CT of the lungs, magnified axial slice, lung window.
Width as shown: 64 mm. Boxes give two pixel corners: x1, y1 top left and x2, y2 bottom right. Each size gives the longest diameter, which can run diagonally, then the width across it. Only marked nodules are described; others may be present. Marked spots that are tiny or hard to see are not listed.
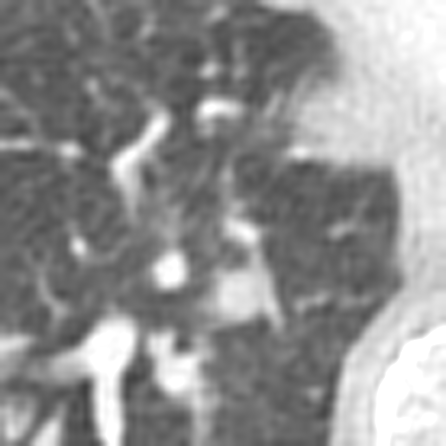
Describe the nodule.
This slice shows a round solid nodule of about 0.9 x 0.8 cm in the lung, away from the chest wall.
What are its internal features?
It is dense throughout, with no ground-glass part.
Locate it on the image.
Its bounding box is x1=220 y1=271 x2=270 y2=322.